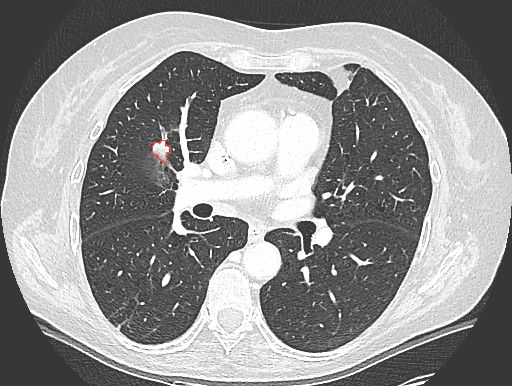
Thoracic CT, axial image, lung window settings.
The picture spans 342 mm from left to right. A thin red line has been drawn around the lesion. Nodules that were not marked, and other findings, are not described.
- Findings: A solid nodule is seen in the right mid zone, surrounded by aerated lung; it measures about 14 by 11 mm on this slice.
- Appearance: It is dense throughout, with no ground-glass part.
- Impression: Solid nodule in the mid zone of the right lung, 14 mm.